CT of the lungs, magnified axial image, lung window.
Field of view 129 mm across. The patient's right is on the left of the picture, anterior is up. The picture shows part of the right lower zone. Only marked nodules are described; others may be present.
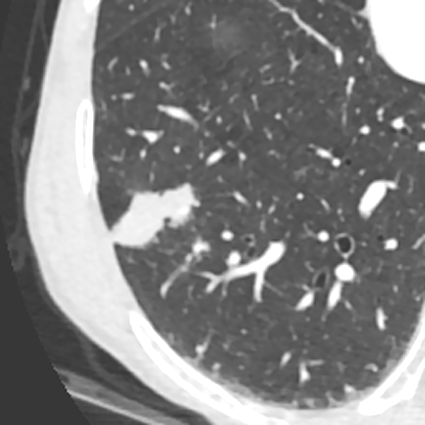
Findings: There is a solid nodule in the lower zone of the right lung, measuring about 2.7 x 1.5 cm. It is dense throughout, with no ground-glass part.